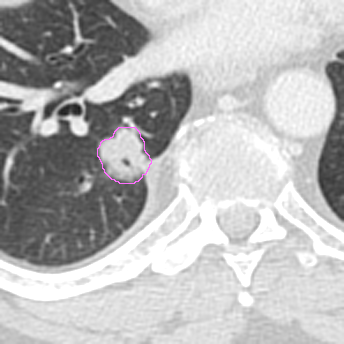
CT of the chest, magnified transverse slice, lung window settings.
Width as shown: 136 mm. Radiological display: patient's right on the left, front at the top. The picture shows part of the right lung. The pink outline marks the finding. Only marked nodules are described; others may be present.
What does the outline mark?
Solid nodule in the right lung, about 22 by 21 mm.